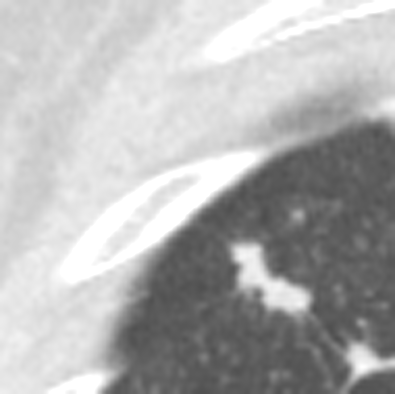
Thoracic CT, targeted sagittal reformat, lung window settings.
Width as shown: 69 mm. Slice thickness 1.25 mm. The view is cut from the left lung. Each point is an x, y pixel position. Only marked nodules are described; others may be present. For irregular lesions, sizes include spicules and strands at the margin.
- Findings: This plane shows at least two nodules. (1) 1.8 x 0.8 cm cluster of touching nodules or irregular nodule in the left lung, at (252, 267). (2) Pulmonary nodule, 0.7 x 0.5 cm, in the left lung, at (362, 355).
- Impression: Multiple pulmonary nodules, up to 1.8 cm here.